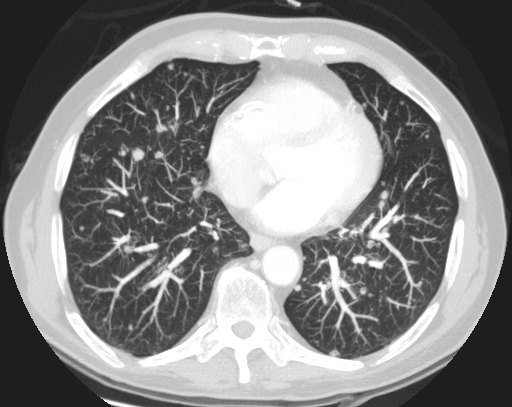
Chest CT, 9 mm axial MIP, lung window.
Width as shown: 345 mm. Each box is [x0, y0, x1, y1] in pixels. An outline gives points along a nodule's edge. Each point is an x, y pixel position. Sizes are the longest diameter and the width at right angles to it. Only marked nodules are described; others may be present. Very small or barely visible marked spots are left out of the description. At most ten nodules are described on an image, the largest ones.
Numerous pulmonary nodules are seen on this projection. (1) 7 mm nodule in the right lower zone, within [123, 245, 132, 254]. (2) 10 by 9 mm solid nodule in the right lower lung, outline 134,149 131,154 131,157 137,161 142,160 145,154 142,149. (3) 6 mm nodule in the right lower lung, within [155, 151, 163, 160]. (4) 7 mm nodule in the right lower zone, anteriorly, within [157, 123, 164, 132]. (5) Nodule, 6 mm, in the lower zone of the right lung, within [189, 177, 196, 183]. (6) 8 mm nodule in the right lower zone, within [193, 187, 202, 195]. (7) Nodule, 6 mm, in the left lower zone, posteriorly, within [294, 284, 300, 293]. (8) 5 mm nodule in the left lower lung, posteriorly, within [331, 351, 338, 357]. (9) Nodule, 7 mm, in the lower zone of the left lung, posterior, within [359, 286, 369, 295]. (10) 8 mm nodule in the left lower lung, within [379, 190, 389, 200].